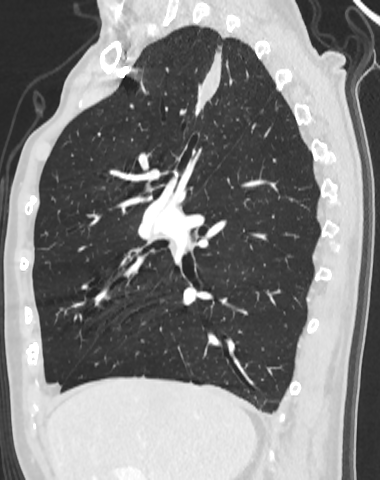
Chest CT, sagittal reformatted image, lung window settings.
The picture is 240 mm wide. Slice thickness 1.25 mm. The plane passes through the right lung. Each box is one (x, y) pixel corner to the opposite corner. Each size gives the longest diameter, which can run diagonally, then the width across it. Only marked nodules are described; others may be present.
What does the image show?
This plane shows an elongated opacity of about 40 x 10 mm in the right upper lobe.
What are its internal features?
It is of uniform soft-tissue density and hides the vessels within it.
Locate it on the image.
It lies within (197, 52) to (222, 110).